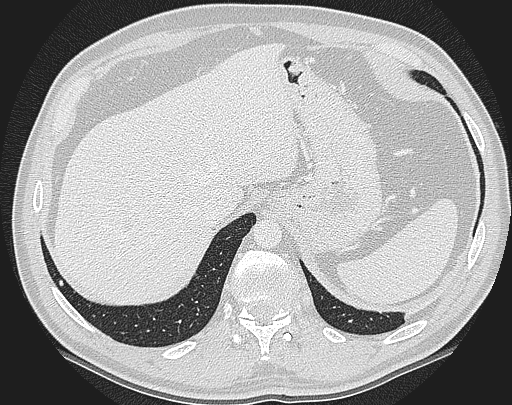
CT of the lungs, transverse slice, lung window.
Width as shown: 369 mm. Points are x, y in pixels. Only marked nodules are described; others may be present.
There is a nodule in the basal zone of the right lung, peripheral, measuring about 4 mm. Location on the image: (61, 282).